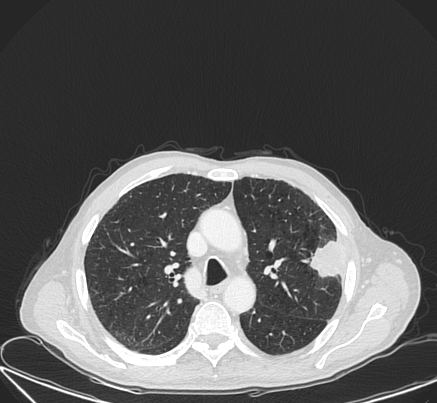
Chest CT with intravenous contrast, axial slice, lung window settings.
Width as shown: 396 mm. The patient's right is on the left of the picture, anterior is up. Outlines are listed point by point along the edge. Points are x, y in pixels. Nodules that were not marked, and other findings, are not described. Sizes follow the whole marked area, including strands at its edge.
Description: There is a solid mass in the left upper lobe, against the costal pleura, measuring about 51 x 43 mm. It is dense throughout, with no ground-glass part. Its outline runs through 338,231 336,243 329,242 324,248 318,248 312,253 311,258 301,261 310,262 310,267 318,270 321,277 340,274 343,287 348,256.
Impression: 51 mm solid mass in the left upper lobe.